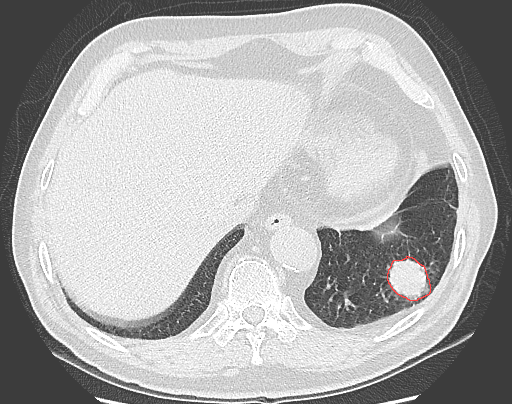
CT of the chest, axial image, lung window.
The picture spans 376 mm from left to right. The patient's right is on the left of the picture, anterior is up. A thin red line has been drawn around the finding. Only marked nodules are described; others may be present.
- Findings: Solid mass in the left lower lobe, about 3.5 x 2.7 cm.
- Appearance: It is dense throughout, with no ground-glass part.